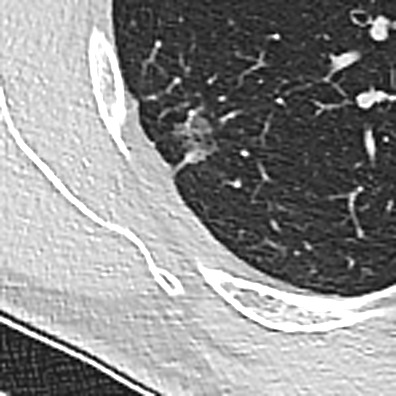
Chest CT, six enlarged axial slices from top to bottom, lung window.
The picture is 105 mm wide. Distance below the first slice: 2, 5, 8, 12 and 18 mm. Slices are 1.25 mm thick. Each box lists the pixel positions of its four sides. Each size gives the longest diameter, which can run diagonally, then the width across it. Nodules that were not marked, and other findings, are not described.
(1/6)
Solid nodule in the lung, about 12 by 11 mm. Position: left=177, top=118, right=218, bottom=162.
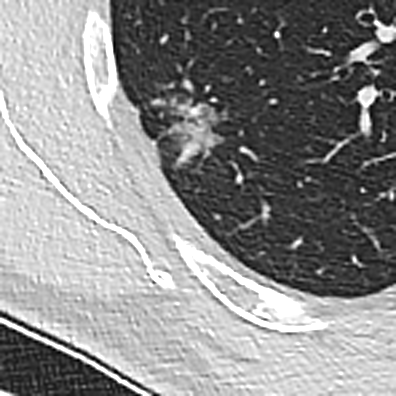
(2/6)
At this level it is about 19 by 16 mm. Location on the image: left=171, top=102, right=224, bottom=170.
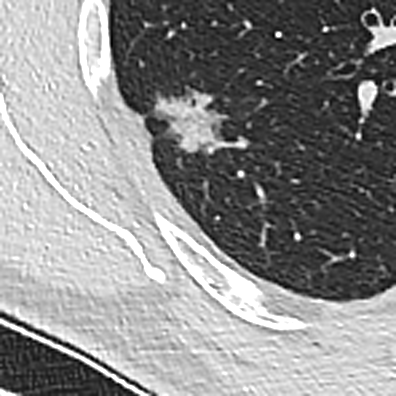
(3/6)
About 21 by 16 mm here. It lies within left=153, top=91, right=226, bottom=154.
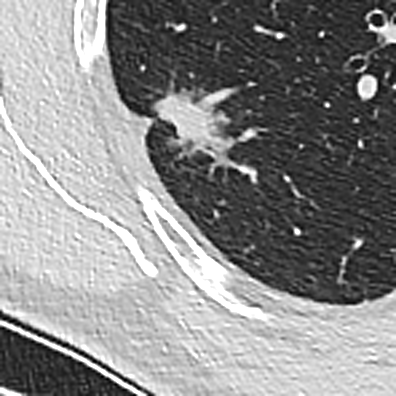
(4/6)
At this level it is about 24 by 14 mm. It is of uniform soft-tissue density and hides the vessels within it. Position: left=147, top=94, right=234, bottom=157.
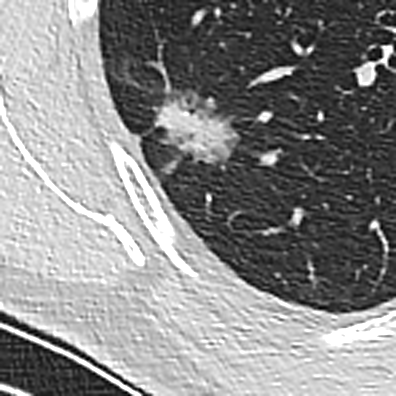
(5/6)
At this level it is about 24 by 14 mm. Its bounding box is left=153, top=102, right=237, bottom=165.
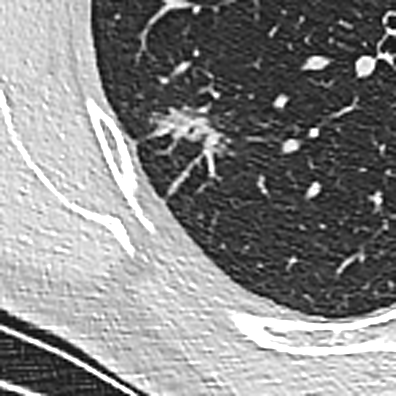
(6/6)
At this level it is about 18 by 10 mm. It lies within left=155, top=110, right=223, bottom=151.
Conclusion: Solid nodule in the lung, up to 24 mm on these images.